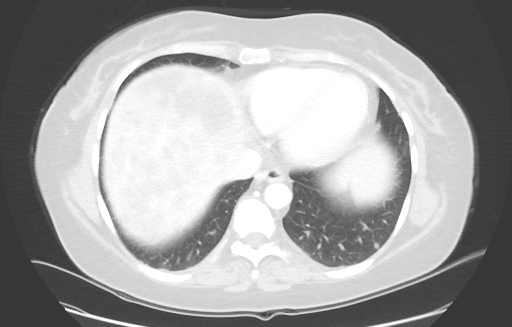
Chest CT, axial slice, lung window (level -600, width 1500 HU).
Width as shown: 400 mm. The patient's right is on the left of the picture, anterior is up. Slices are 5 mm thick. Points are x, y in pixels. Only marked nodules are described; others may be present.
On this image: A nodule is seen in the left basal lung, posterior, abutting the pleura; it measures about 5 mm on this slice. It lies at (377, 245).
Impression: Left basal lung: nodule, 5 mm.